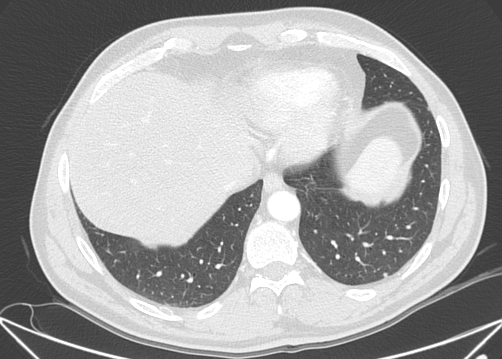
Chest CT, axial image, lung window (level -600, width 1600 HU).
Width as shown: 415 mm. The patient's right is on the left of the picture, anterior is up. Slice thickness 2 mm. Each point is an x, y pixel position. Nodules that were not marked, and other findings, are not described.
{"findings": "Nodule in the lower zone of the left lung, posterior, in contact with the chest wall pleura, about 0.4 x 0.4 cm.", "position": "(385, 275).", "impression": "Left lower lung: nodule, 0.4 cm in average diameter."}